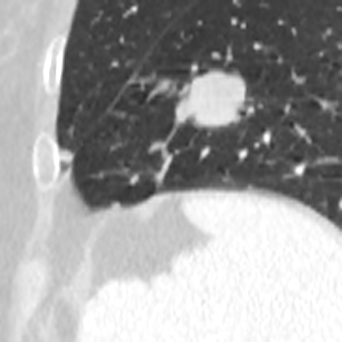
Thoracic CT, magnified sagittal reconstruction, lung window settings.
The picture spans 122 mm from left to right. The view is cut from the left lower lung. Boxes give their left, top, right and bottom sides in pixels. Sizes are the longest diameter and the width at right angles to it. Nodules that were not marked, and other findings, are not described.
On this image: This plane shows a solid nodule of about 27 by 20 mm in the left lower zone. It is of uniform soft-tissue density and hides the vessels within it. It lies within left=177, top=70, right=243, bottom=125.
Summary: Left lower zone: solid nodule, 27 mm.